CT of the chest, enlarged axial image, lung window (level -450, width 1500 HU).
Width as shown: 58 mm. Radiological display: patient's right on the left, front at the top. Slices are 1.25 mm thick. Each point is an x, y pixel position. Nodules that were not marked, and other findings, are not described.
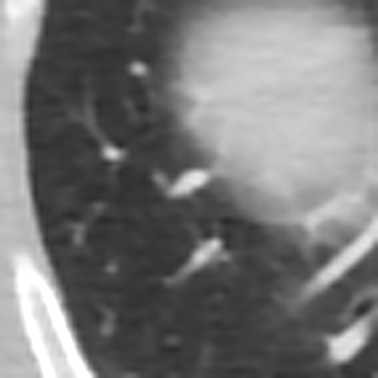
There is a nodule in the lung, measuring about 4 x 2 mm. Position: (198, 182).